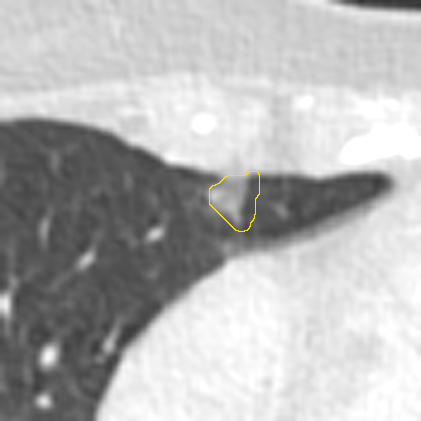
Thoracic CT, enlarged transverse slice, lung window settings.
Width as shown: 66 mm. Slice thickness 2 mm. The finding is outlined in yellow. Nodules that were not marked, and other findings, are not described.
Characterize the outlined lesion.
This slice shows a solid nodule of about 9 mm in the lung.